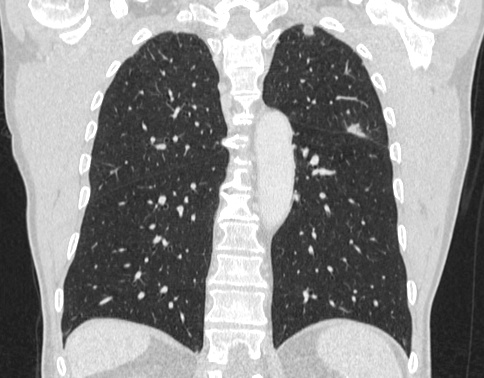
Thoracic CT, contrast-enhanced, coronal reformat, lung window settings.
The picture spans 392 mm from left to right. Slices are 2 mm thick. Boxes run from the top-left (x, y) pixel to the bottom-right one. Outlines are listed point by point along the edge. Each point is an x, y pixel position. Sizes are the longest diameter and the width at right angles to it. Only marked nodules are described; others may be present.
On this image: Two nodules are seen on this plane. (1) 13 by 11 mm solid nodule in the left upper lobe, within (303, 23) to (314, 35). (2) 18 by 10 mm solid nodule in the left lung, outline 346,126 346,130 350,131 354,135 366,136 365,132 359,128 360,126 359,124 353,124 349,127.
Summary: Multiple pulmonary nodules in the left lung, up to 18 mm here.